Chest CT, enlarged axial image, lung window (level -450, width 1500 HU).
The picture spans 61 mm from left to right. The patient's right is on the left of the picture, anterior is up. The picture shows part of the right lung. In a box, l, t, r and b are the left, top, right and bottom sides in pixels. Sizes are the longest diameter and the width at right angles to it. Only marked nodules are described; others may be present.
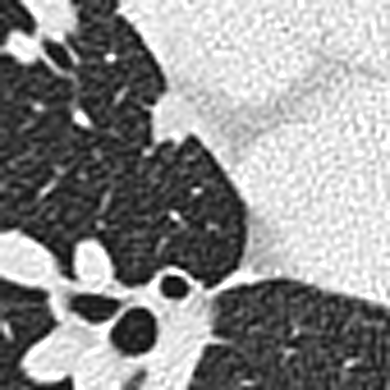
- Findings: Ovoid solid nodule in the right lung, about 9 x 7 mm.
- Position: l=151, t=92, r=192, b=150.
- Impression: 9 mm solid nodule in the right lung.